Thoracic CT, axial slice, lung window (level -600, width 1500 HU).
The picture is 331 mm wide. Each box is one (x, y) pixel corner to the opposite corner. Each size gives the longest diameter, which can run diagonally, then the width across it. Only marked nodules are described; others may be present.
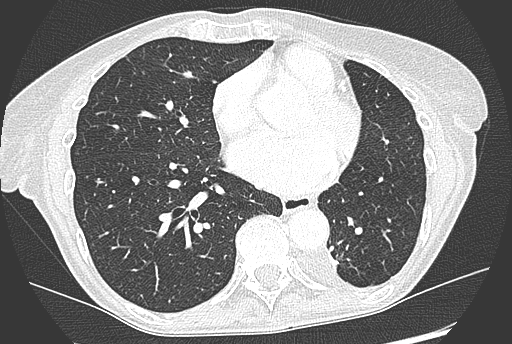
There is a solid nodule in the right lung, anterior, measuring about 6 x 4 mm. Its bounding box is (183, 72) to (192, 78).